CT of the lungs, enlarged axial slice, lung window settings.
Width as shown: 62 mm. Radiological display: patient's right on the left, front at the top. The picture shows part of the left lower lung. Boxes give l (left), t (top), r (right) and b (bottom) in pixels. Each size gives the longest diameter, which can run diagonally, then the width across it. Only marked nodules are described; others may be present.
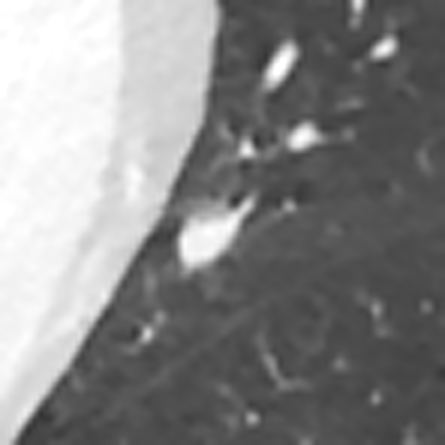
- Findings: This slice shows an ovoid solid pulmonary nodule of about 12 by 6 mm in the lower zone of the left lung.
- Position: Its bounding box is l=180, t=213, r=239, b=279.